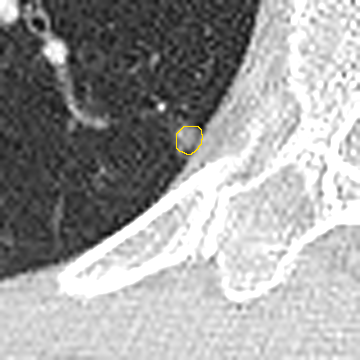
CT of the lungs, enlarged axial slice, lung window (level -450, width 1500 HU).
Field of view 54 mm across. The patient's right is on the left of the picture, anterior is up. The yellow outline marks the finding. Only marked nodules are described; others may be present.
A solid nodule is seen in the lung; it measures about 0.4 x 0.3 cm on this slice.